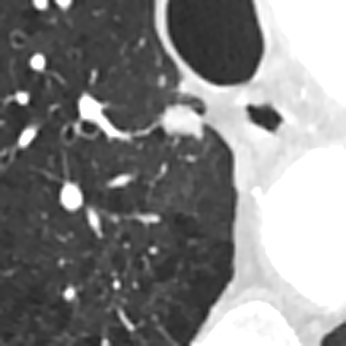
CT of the lungs, axial slice, magnified, lung window.
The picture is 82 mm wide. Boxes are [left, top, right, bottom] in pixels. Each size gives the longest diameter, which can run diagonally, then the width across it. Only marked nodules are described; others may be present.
Findings: This slice shows a solid nodule of about 1.2 x 1.0 cm in the lung. Its bounding box is [162, 102, 205, 141].